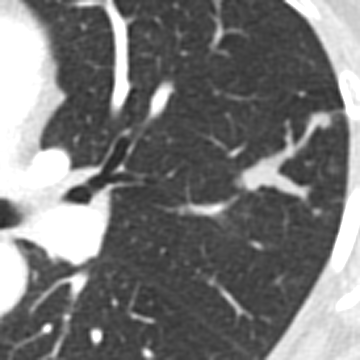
CT of the lungs, magnified transverse slice, lung window settings.
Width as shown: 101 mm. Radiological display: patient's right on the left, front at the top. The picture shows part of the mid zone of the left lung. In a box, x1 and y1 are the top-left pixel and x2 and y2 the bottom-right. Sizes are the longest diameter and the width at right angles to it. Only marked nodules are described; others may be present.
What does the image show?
Solid lung nodule in the left mid lung, about 1.1 x 0.7 cm. It is larger on the slices above.
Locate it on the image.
It lies within x1=244 y1=163 x2=278 y2=191.